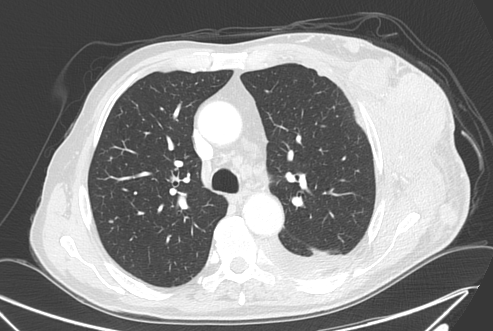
Thoracic CT with intravenous contrast, axial image at the level of the upper lung zones, lung window (level -600, width 1500 HU).
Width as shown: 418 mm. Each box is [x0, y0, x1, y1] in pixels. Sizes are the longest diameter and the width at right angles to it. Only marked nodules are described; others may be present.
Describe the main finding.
Cluster of touching nodules or irregular nodule in the right upper zone, about 9 mm.
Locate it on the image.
It lies within [171, 174, 180, 182].